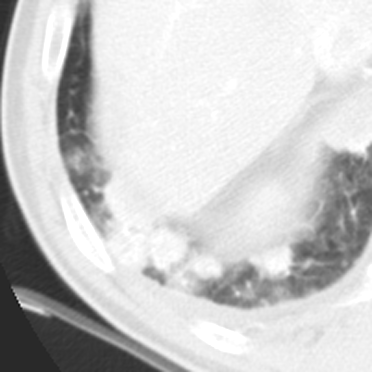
Thoracic CT, enlarged transverse slice, lung window (level -550, width 1400 HU).
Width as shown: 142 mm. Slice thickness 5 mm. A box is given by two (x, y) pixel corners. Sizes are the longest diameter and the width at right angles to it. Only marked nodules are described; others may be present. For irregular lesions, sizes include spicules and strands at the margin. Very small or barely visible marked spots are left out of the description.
- Findings: This slice shows at least four lesions. (1) Nodule, 6 mm, within (70, 148)-(84, 165). (2) Solid mass, 40 by 26 mm, within (102, 180)-(188, 267). (3) 22 by 12 mm cluster of touching nodules or irregular nodule, within (167, 254)-(219, 290). (4) Solid nodule, 17 by 12 mm, within (248, 246)-(291, 278).